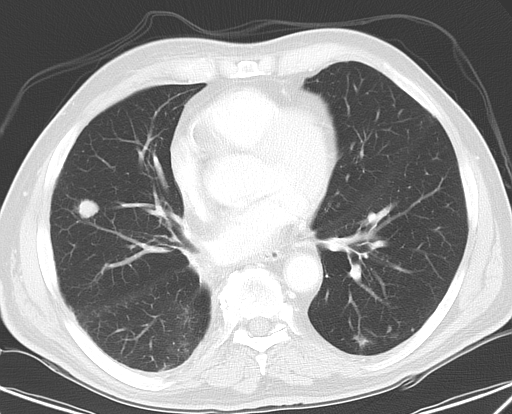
CT of the chest, transverse slice, lung window settings.
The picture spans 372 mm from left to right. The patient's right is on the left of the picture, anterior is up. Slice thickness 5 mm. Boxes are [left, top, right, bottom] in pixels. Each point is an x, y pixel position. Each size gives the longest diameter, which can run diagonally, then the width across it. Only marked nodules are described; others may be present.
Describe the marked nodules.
Three nodules are seen on this slice. (1) 17 x 15 mm solid nodule in the right lung, surrounded by aerated lung, within [78, 200, 99, 218]. (2) Nodule, 10 x 9 mm, in the left lung, posteriorly, close to the pleura, within [355, 335, 367, 346]. (3) 3 mm nodule in the left lung, posterior, abutting the pleura, at (412, 330).